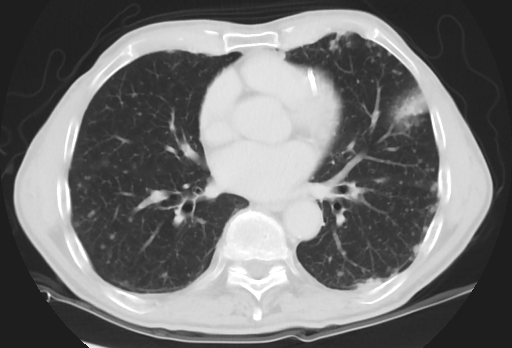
Thoracic CT with intravenous contrast, an overview slice, then enlarged views.
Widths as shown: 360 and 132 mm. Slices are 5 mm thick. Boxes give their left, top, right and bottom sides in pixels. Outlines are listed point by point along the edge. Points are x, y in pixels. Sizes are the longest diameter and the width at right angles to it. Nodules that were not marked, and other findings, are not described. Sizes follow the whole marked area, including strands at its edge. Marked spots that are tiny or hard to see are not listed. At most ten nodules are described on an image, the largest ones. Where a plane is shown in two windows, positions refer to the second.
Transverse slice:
This slice shows many lesions. (1) 7 x 5 mm nodule in the right lower lung, within left=86, top=210, right=95, bottom=218. (2) 7 x 5 mm nodule in the left lung, posteriorly, within left=335, top=270, right=344, bottom=276. (3) Cluster of touching nodules or irregular nodule, 21 x 14 mm, in the left lung, anteriorly, against the costal pleura, within left=329, top=31, right=353, bottom=50. (4) 11 x 5 mm nodule in the left lung, anteriorly, in contact with the chest wall pleura, within left=365, top=39, right=379, bottom=48. (5) Elongated, band-like lesion, 36 x 11 mm, in the left lung, posterior, in contact with the chest wall pleura, outline (401, 269) (396, 268) (391, 274) (387, 276) (370, 275) (359, 282) (352, 283) (356, 289) (378, 288) (396, 278). (6) 9 x 4 mm nodule in the left lung, anterior, within left=391, top=69, right=402, bottom=76. (7) Mass, 36 x 25 mm, in the left lung, abutting the pleura, within left=389, top=85, right=428, bottom=130. (8) Nodule, 6 mm, in the left lung, posteriorly, within left=422, top=225, right=429, bottom=234. (9) 9 x 5 mm nodule in the left lung, abutting the pleura, within left=429, top=204, right=436, bottom=216. (10) Nodule, 7 x 5 mm, in the lower zone of the left lung, within left=431, top=183, right=438, bottom=191.
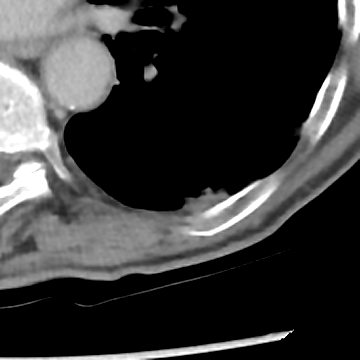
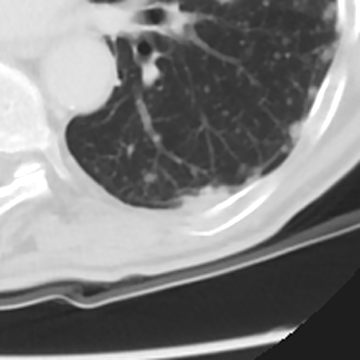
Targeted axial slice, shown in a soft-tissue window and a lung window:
This slice shows at least five lesions. (1) 7 x 5 mm nodule, within left=140, top=170, right=158, bottom=183. (2) 36 x 11 mm elongated, band-like lesion, in contact with the chest wall pleura, within left=172, top=167, right=266, bottom=208. (3) 7 x 5 mm nodule, within left=307, top=84, right=320, bottom=101. (4) Nodule, 9 x 5 mm, abutting the pleura, within left=320, top=44, right=334, bottom=67. (5) 8 x 5 mm nodule, within left=324, top=4, right=338, bottom=20.
Conclusion: Multiple pulmonary lesions in both lungs.